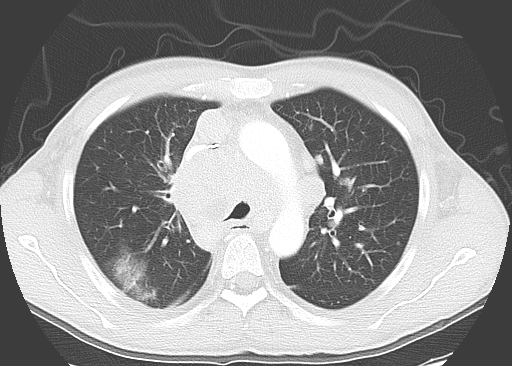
CT of the chest, contrast-enhanced, series of four axial images, cranial to caudal, lung window.
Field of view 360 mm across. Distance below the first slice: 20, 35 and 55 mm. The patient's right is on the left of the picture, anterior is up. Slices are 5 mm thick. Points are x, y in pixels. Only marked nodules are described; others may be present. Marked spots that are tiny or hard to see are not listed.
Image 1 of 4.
This slice shows two pulmonary nodules. (1) 7 by 5 mm solid nodule in the left lung, at (319, 158). (2) Nodule, 4 mm, in the left lung, peripheral, at (399, 243).
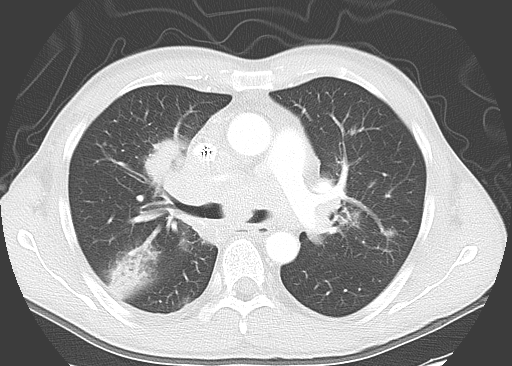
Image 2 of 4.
This slice shows a nodule of about 3 mm in the right lung, anterior, away from the chest wall. Location on the image: (105, 144).
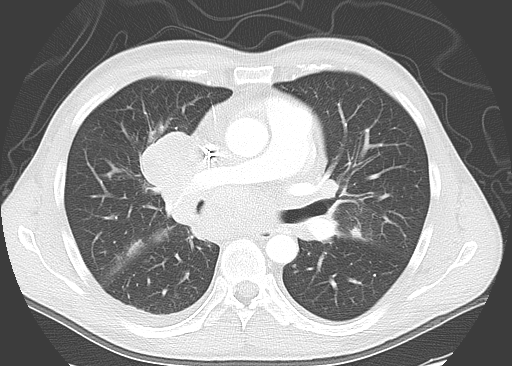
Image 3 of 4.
Two nodules are seen on this slice. (1) 4 mm nodule in the left lung, posterior, at (294, 265). (2) Solid nodule, 8 mm, in the left lung, surrounded by aerated lung, at (356, 233).
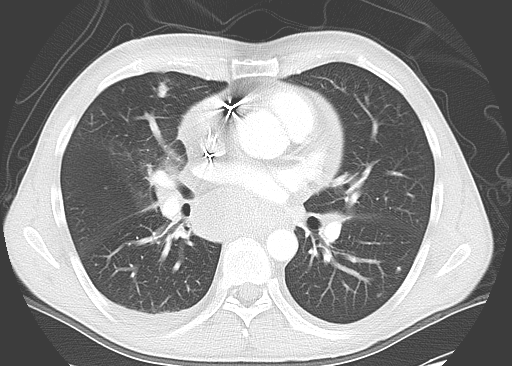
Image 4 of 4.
There are two pulmonary nodules on this slice. (1) 11 by 8 mm solid nodule in the right lung, anteriorly, close to the pleura, at (163, 90). (2) 4 mm nodule in the left lung, posterior, close to the pleura, at (398, 268).
Summary: Multiple pulmonary nodules in both lungs.